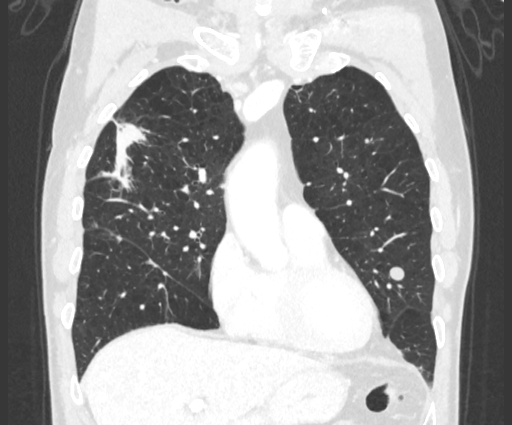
Thoracic CT, contrast-enhanced, coronal reconstruction, lung window.
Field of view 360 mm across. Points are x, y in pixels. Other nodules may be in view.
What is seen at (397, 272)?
Solid pulmonary nodule in the lower zone of the left lung, about 1.0 x 0.8 cm.